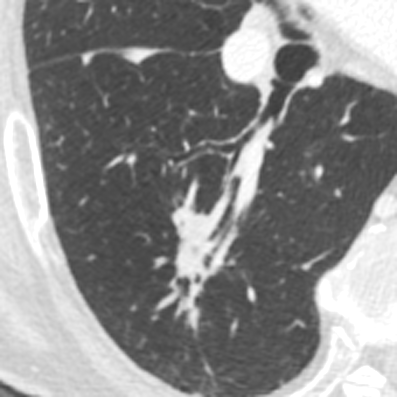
CT of the chest, axial slice, magnified, lung window settings.
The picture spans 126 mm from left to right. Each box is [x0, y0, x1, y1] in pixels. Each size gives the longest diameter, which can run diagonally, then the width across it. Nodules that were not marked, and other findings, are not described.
- Findings: This slice shows a solid nodule of about 24 x 14 mm in the lung.
- Position: [175, 208, 215, 281].